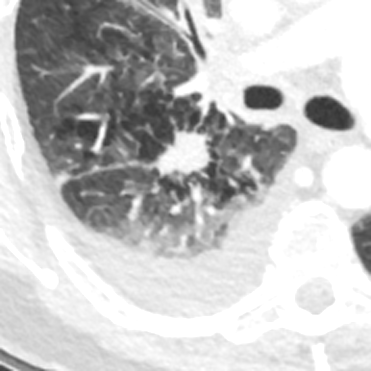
CT of the lungs, targeted axial image, lung window settings.
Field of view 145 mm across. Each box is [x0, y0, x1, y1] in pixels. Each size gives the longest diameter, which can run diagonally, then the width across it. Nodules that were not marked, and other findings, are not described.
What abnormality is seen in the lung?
This slice shows a solid lesion of about 23 by 17 mm in the lung.
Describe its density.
It is dense throughout, with no ground-glass part.
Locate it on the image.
Its bounding box is [156, 133, 210, 176].